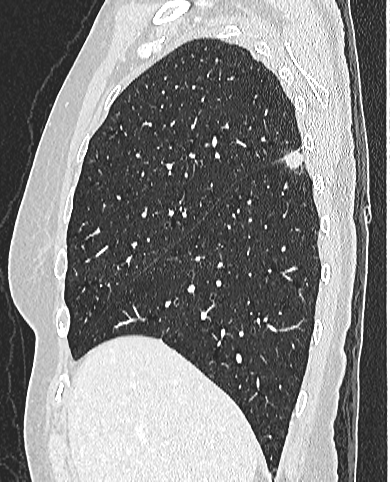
CT of the chest, sagittal reformat, lung window.
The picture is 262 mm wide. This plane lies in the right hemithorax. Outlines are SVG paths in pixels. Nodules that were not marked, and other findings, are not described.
Solid nodule in the right lung, posteriorly, about 14 by 12 mm. It is of uniform soft-tissue density and hides the vessels within it. Its outline runs through M291 151L289 154L285 155L286 165H288L290 168H297L302 163L303 155L299 151Z.